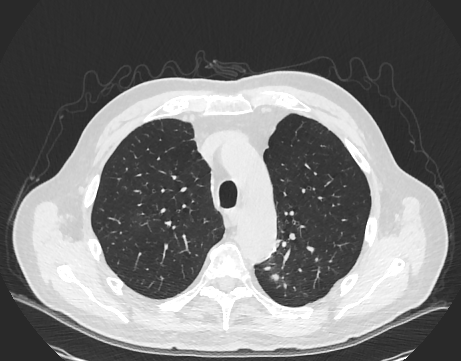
Thoracic CT, axial image, lung window (level -550, width 1400 HU).
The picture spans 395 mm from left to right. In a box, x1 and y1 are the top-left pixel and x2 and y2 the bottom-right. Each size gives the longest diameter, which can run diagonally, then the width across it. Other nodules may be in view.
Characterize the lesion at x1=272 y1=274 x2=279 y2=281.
Solid nodule in the left lung, posteriorly, surrounded by aerated lung, about 7 mm.